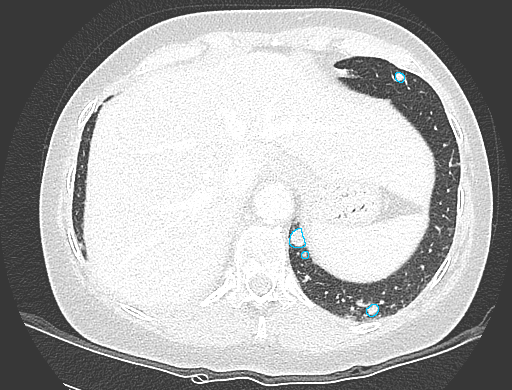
CT of the chest, axial slice, lung window (level -600, width 1500 HU).
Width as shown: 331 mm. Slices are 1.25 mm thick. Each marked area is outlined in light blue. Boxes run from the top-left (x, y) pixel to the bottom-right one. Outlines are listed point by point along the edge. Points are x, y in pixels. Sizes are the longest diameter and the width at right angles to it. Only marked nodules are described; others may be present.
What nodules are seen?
Four nodules are seen on this slice. (1) 12 x 10 mm nodule in the basal zone of the left lung, outline 300,229 296,230 291,235 290,243 294,246 301,246 304,244. (2) Nodule, 4 mm, in the basal zone of the left lung, posteriorly, at (305, 254). (3) Nodule, 8 x 6 mm, in the basal zone of the left lung, posterior, within (367, 305) to (377, 315). (4) Nodule, 6 mm, in the basal zone of the left lung, anteriorly, within (396, 73) to (403, 81).